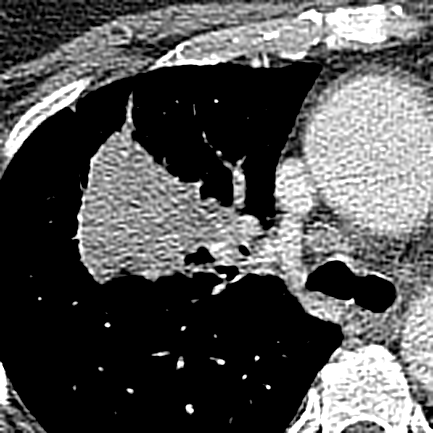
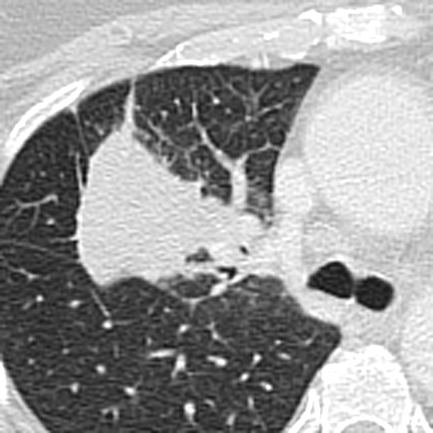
CT of the chest, axial image, magnified, shown in a soft-tissue window and a lung window.
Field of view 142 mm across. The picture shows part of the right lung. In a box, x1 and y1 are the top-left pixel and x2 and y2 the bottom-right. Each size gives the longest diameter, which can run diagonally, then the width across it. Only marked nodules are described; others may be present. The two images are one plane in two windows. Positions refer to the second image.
Description: This slice shows a solid mass of about 60 x 55 mm in the right lung. On the soft-tissue window it remains visible, about 60 HU. It lies within x1=79 y1=115 x2=260 y2=289.
Summary: 60 mm solid mass in the right lung.